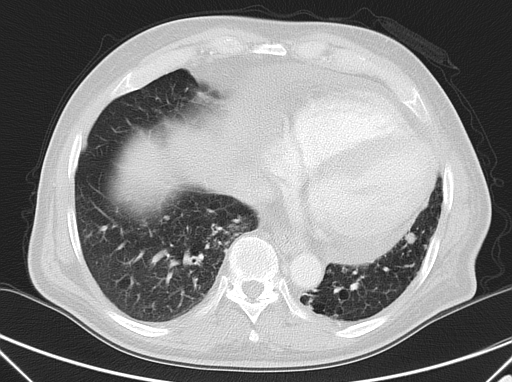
CT of the lungs with intravenous contrast, axial slice, lung window (level -450, width 1500 HU).
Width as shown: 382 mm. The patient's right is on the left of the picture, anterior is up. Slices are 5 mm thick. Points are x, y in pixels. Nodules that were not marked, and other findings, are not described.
{"findings": "Three nodules are seen on this slice. (1) Nodule, 0.5 x 0.4 cm, in the right lung, at (168, 218). (2) 1.0 x 0.9 cm nodule in the lower zone of the left lung, at (411, 237). (3) Nodule, 0.4 x 0.3 cm, in the left lower zone, against the costal pleura, at (426, 247).", "impression": "Multiple pulmonary nodules in both lungs, up to 1.0 cm here."}